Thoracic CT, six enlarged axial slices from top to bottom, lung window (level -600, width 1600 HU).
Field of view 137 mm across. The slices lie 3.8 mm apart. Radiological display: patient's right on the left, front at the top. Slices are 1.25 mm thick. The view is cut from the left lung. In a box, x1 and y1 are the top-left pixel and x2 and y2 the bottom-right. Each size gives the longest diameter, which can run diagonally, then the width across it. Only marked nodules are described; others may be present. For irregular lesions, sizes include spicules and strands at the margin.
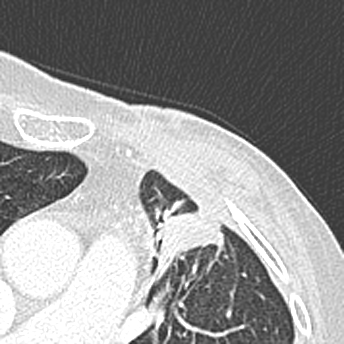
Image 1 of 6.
Solid mass in the left lung, about 32 by 22 mm. Position: x1=157 y1=211 x2=221 y2=269.
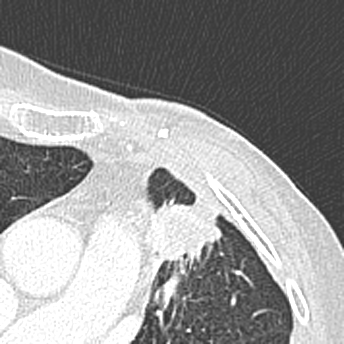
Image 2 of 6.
About 29 by 23 mm here. It lies within x1=151 y1=200 x2=219 y2=260.
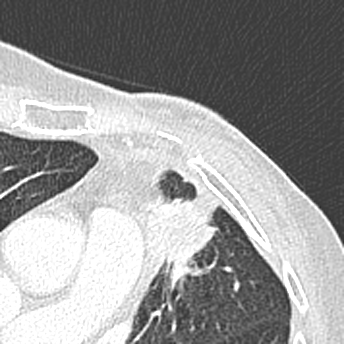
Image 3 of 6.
The mass measures about 32 by 25 mm here. It is dense throughout, with no ground-glass part. Location on the image: x1=149 y1=194 x2=217 y2=262.
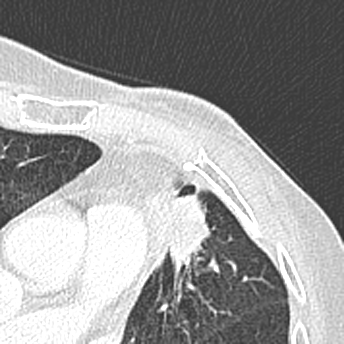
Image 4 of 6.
It measures about 31 by 17 mm on this slice. Location on the image: x1=172 y1=195 x2=209 y2=271.
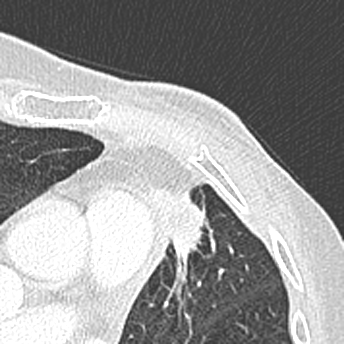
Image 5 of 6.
At this level it is about 23 by 12 mm. It is larger on the slices above. Location on the image: x1=174 y1=205 x2=204 y2=261.
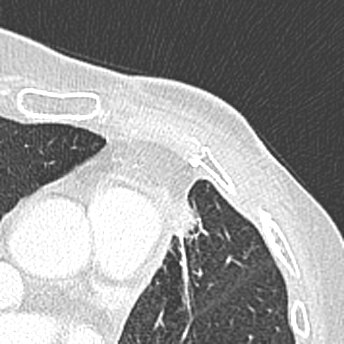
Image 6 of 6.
About 12 by 8 mm here. It is larger on the slices above. It lies within x1=174 y1=206 x2=197 y2=235.
Impression: Solid mass in the left lung, up to 32 mm on these images. A lung mass over 3 cm is treated as cancer until proven otherwise and usually needs PET/CT and tissue sampling.